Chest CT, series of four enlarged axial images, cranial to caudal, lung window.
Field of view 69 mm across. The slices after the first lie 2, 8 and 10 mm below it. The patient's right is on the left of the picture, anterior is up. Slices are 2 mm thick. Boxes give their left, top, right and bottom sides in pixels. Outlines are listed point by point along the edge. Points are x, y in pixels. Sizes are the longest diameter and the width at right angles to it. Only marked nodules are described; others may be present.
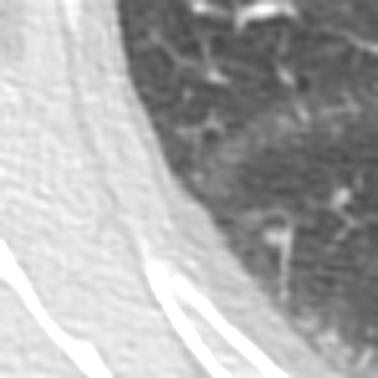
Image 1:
Two nodules are seen on this slice. (1) Solid nodule, 0.4 x 0.3 cm, outline (271, 238) (274, 244) (287, 244) (290, 233) (279, 230). (2) Nodule, 0.3 x 0.2 cm, within left=337, top=194, right=351, bottom=203.
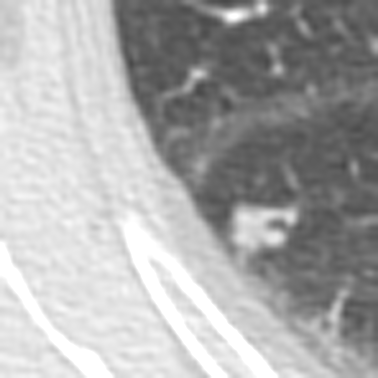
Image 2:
Solid nodule in the lung, about 0.9 x 0.7 cm. Its edge follows (264, 209) (242, 210) (235, 218) (235, 241) (248, 254) (263, 244) (269, 232) (270, 214).
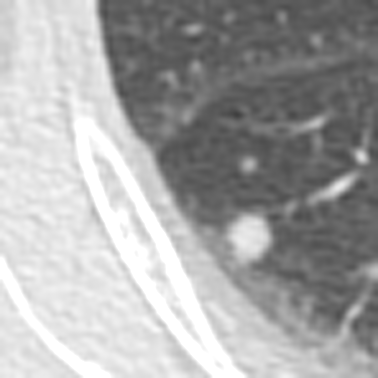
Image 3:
There are two pulmonary nodules on this slice. (1) Nodule, 0.3 x 0.2 cm, within left=246, top=160, right=259, bottom=173. (2) 0.9 x 0.8 cm solid nodule, outline (247, 215) (231, 226) (230, 246) (237, 259) (254, 265) (274, 248) (275, 234) (259, 216).
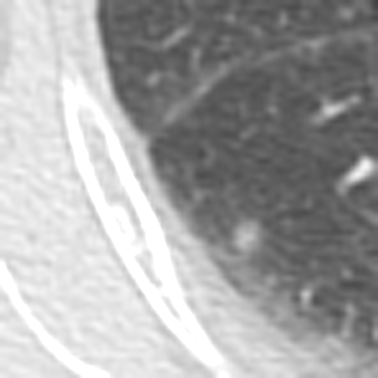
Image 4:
Solid nodule in the lung, about 0.4 x 0.4 cm. This slice passes near its lower edge. Location on the image: left=240, top=225, right=259, bottom=247.
Impression: Multiple pulmonary nodules.